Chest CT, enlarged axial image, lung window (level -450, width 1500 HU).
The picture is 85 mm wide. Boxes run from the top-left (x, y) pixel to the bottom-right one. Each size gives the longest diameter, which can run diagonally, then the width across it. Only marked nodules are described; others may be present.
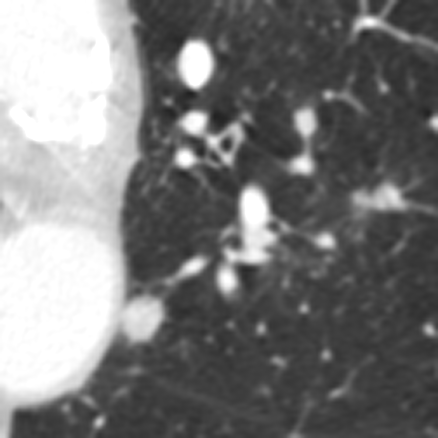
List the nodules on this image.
There are two pulmonary nodules on this slice. (1) Solid nodule, 1.0 x 0.7 cm, against the mediastinum or hilum, within (125, 299) to (166, 343). (2) Solid nodule, 1.1 x 0.7 cm, within (351, 181) to (406, 215).